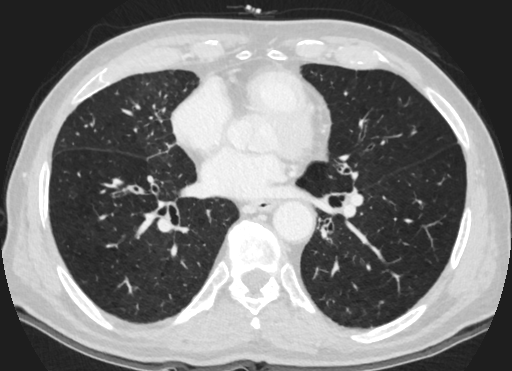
Thoracic CT with intravenous contrast, series of four axial images, cranial to caudal, lung window.
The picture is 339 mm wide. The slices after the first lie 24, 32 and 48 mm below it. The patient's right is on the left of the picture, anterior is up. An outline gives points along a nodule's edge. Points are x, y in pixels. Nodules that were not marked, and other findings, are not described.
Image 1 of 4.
No nodule is marked on this slice.
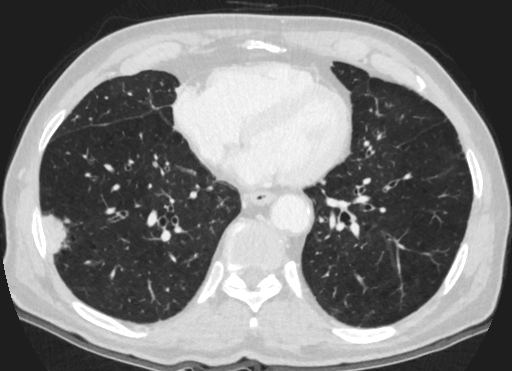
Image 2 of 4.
A solid lung mass is seen in the right lower zone; it measures about 26 by 13 mm on this slice. It is larger on the slices below. Its edge follows (48, 215) (46, 218) (43, 218) (46, 227) (46, 234) (49, 244) (51, 246) (51, 250) (53, 253) (55, 253) (65, 236) (65, 232) (62, 225) (55, 221) (50, 215).
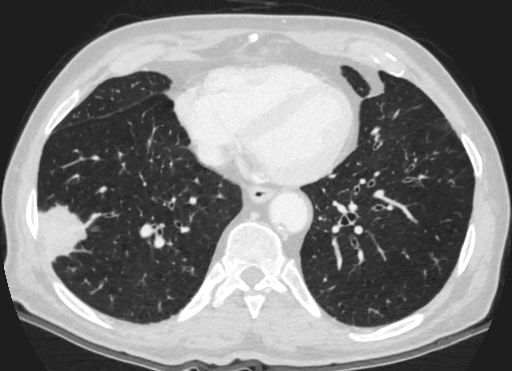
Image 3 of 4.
This slice shows a solid lung mass of about 36 by 30 mm in the lower zone of the right lung, against the costal pleura. Its outline runs through (63, 207) (53, 207) (42, 215) (45, 241) (48, 254) (51, 259) (57, 258) (61, 254) (68, 253) (73, 242) (83, 240) (83, 228) (80, 222) (72, 215) (70, 215).
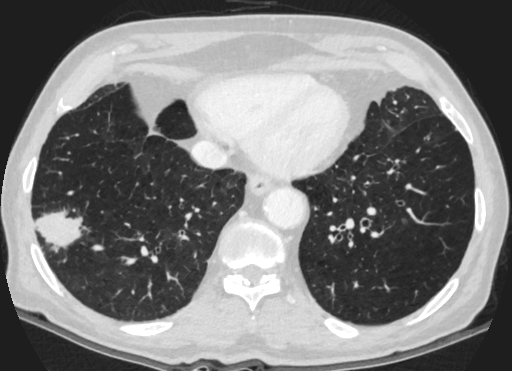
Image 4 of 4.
A solid lung mass is seen in the right lower zone; it measures about 30 by 23 mm on this slice. Its edge follows (80, 218) (67, 218) (62, 211) (62, 213) (53, 213) (46, 218) (39, 219) (37, 221) (37, 224) (44, 238) (55, 245) (66, 245) (74, 241) (79, 235) (79, 224) (81, 221).
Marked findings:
Solid lung mass in the right lower lung, up to 36 mm on these images.